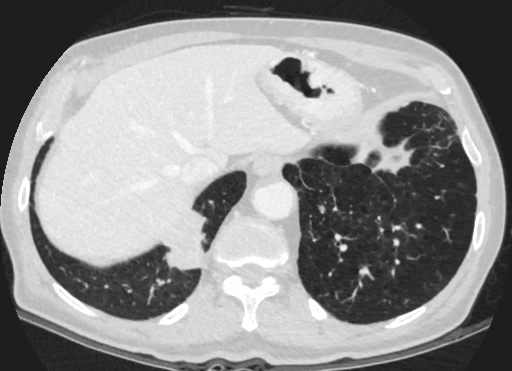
CT of the lungs with intravenous contrast, axial slice, lung window settings.
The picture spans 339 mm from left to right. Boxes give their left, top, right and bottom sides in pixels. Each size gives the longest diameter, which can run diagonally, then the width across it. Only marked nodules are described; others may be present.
Solid mass in the right lower lobe, about 3.9 x 3.1 cm. It is of uniform soft-tissue density and hides the vessels within it. Location on the image: left=162, top=211, right=204, bottom=269.